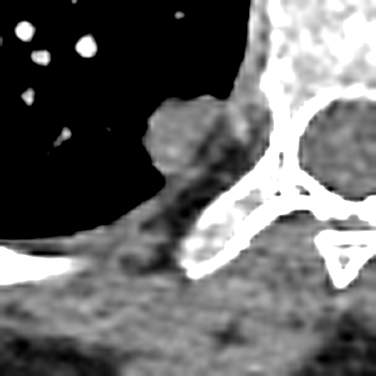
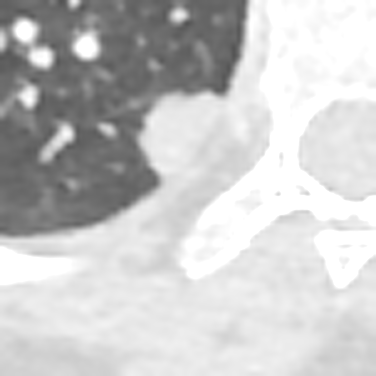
CT of the chest, one pulmonary nodule in several planes.
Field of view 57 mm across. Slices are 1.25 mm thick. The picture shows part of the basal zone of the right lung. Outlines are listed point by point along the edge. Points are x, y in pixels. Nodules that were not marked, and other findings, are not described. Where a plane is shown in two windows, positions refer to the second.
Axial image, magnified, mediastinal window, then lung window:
A solid pulmonary nodule is seen in the right basal zone; it measures about 15 x 10 mm on this slice. It is dense throughout, with no ground-glass part. Its outline runs through 225,100 214,94 164,100 139,136 150,167 166,177 181,171 226,116.
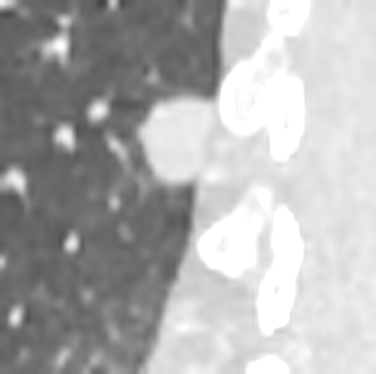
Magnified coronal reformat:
At this level it is about 14 x 11 mm. Its outline runs through 213,100 167,100 141,126 140,146 161,181 187,182 200,171 216,128.
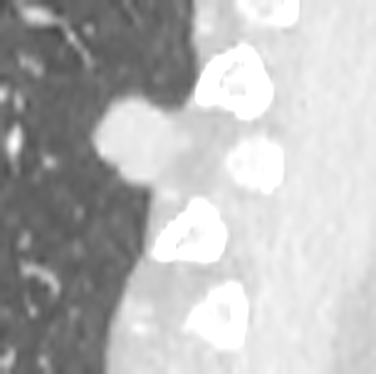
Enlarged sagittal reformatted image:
At this level it is about 13 x 12 mm. Its outline runs through 122,100 100,127 98,143 131,181 153,182 163,172 176,121 144,100.
Impression: Solid pulmonary nodule in the basal zone of the right lung. It has a volume of about 880 mm³ and a craniocaudal extent of 12 mm.